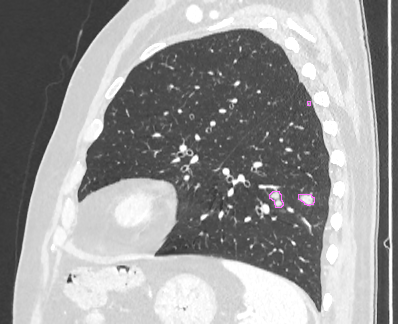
CT of the chest, sagittal reformatted image, lung window (level -600, width 1500 HU).
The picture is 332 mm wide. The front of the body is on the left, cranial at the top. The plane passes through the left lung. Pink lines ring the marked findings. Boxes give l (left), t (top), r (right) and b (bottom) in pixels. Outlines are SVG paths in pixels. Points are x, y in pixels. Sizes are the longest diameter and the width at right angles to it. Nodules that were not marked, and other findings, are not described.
There are three pulmonary nodules on this plane. (1) 14 by 9 mm solid nodule in the left lower lobe, posterior, within l=270, t=192, r=282, b=206. (2) 13 by 8 mm solid nodule in the left lower lobe, posteriorly, outline M299 195V198L303 200L305 203L308 204L312 203L313 198L310 195Z. (3) Nodule, 2 mm, in the left upper lung, posterior, at (308, 102).